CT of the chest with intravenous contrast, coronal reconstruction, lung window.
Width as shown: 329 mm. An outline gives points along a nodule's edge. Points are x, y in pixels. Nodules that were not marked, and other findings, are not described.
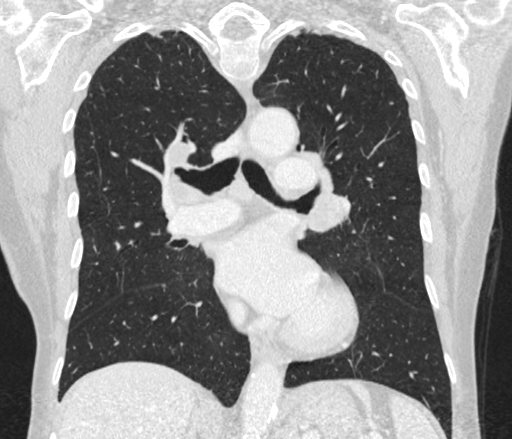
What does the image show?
A solid lung nodule is seen in the right upper lung; it measures about 17 x 13 mm on this plane.
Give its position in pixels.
Outline: 185,143 176,143 170,150 169,159 171,164 174,166 185,164 186,157 190,150 188,145 186,145.